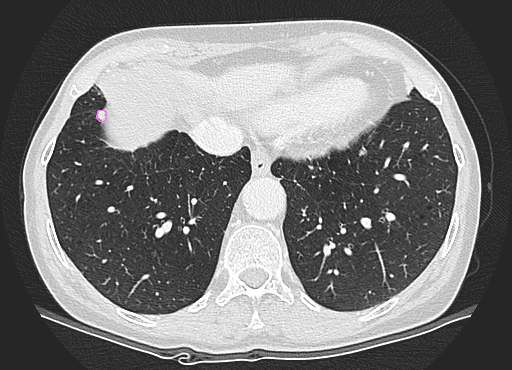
CT of the chest, transverse slice, lung window (level -500, width 1500 HU).
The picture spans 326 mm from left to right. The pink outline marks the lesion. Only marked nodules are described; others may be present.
On this image: Solid nodule in the right lower lung, anteriorly, about 6 mm.
Conclusion: Solid nodule in the right lower zone, mean diameter 6 mm.